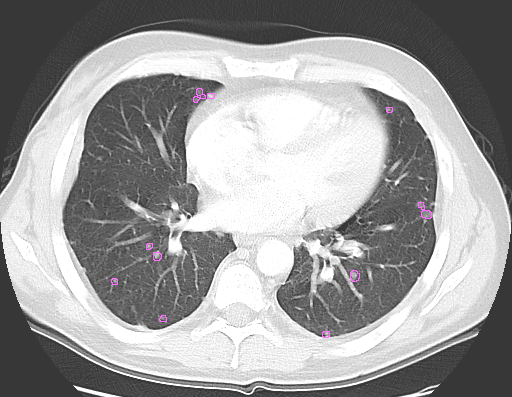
Thoracic CT with intravenous contrast, transverse slice, lung window.
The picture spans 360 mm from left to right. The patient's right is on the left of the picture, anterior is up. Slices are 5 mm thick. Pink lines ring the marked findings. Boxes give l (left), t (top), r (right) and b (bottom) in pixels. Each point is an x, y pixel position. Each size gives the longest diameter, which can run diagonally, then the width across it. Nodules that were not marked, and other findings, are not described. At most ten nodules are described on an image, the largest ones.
- Findings: This slice shows at least 12 nodules. (1) 4 mm nodule in the right lung, posteriorly, at (114, 281). (2) 4 mm nodule in the right lung, away from the chest wall, at (149, 246). (3) Nodule, 5 mm, in the right lung, within l=154, t=253, r=160, b=259. (4) Nodule, 4 mm, in the right lung, posteriorly, close to the pleura, at (163, 318). (5) 4 mm irregular nodule or cluster of touching nodules in the right lower zone, anterior, subpleural, within l=197, t=89, r=204, b=97. (6) Nodule, 4 mm, in the right lung, anteriorly, at (209, 95). (7) Nodule, 4 mm, in the left lung, posteriorly, abutting the pleura, at (325, 334). (8) Nodule, 7 mm, in the left lung, posteriorly, away from the chest wall, within l=351, t=271, r=358, b=280. (9) Nodule, 5 x 3 mm, in the left lung, peripheral, at (420, 204). (10) Nodule, 7 x 5 mm, in the left lung, within l=422, t=211, r=430, b=217.